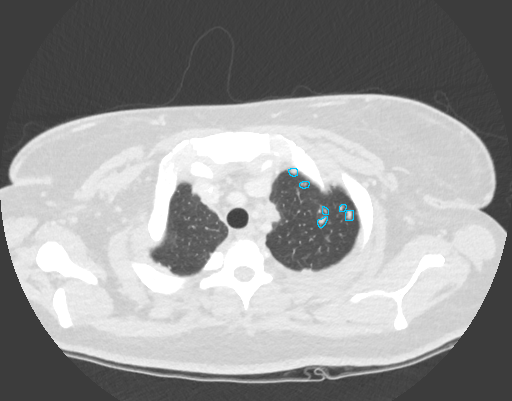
Thoracic CT, transverse slice, lung window.
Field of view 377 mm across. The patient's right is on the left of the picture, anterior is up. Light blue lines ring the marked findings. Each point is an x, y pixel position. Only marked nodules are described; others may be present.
Findings: This slice shows six pulmonary nodules. (1) 0.6 x 0.5 cm nodule in the left apical zone, anteriorly, abutting the pleura, at (293, 172). (2) 0.6 x 0.4 cm nodule in the left apical zone, anteriorly, at (305, 184). (3) 0.8 x 0.4 cm nodule in the left apical lung, surrounded by aerated lung, at (321, 222). (4) Nodule, 0.5 x 0.4 cm, in the apical zone of the left lung, at (325, 211). (5) 0.5 x 0.4 cm nodule in the left apical zone, at (342, 208). (6) 0.7 x 0.6 cm nodule in the apical zone of the left lung, at (349, 215).
IMPRESSION: Multiple pulmonary nodules in the left lung, up to 0.8 cm here.